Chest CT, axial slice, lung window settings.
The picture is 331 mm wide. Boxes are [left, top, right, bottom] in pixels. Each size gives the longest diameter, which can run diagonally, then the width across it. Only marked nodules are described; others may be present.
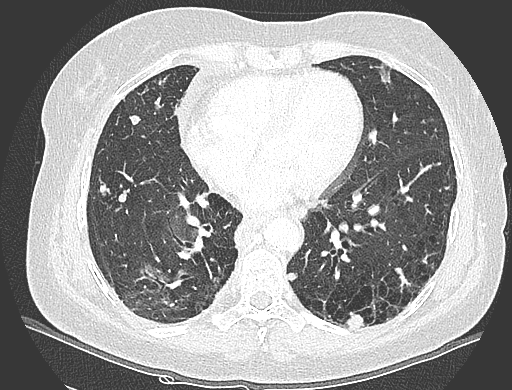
There are six pulmonary nodules on this slice. (1) Pulmonary nodule, 7 by 5 mm, in the right lower lung, within [100, 184, 106, 194]. (2) 6 mm pulmonary nodule in the right lower zone, surrounded by aerated lung, within [119, 195, 126, 202]. (3) Pulmonary nodule, 8 by 6 mm, in the right lower lung, anteriorly, within [130, 116, 141, 125]. (4) Pulmonary nodule, 6 mm, in the lower zone of the left lung, posteriorly, within [287, 273, 297, 282]. (5) 8 by 6 mm pulmonary nodule in the left lower lung, surrounded by aerated lung, within [339, 221, 348, 233]. (6) Pulmonary nodule, 12 by 12 mm, in the lower zone of the left lung, posteriorly, in contact with the chest wall pleura, within [346, 315, 364, 331].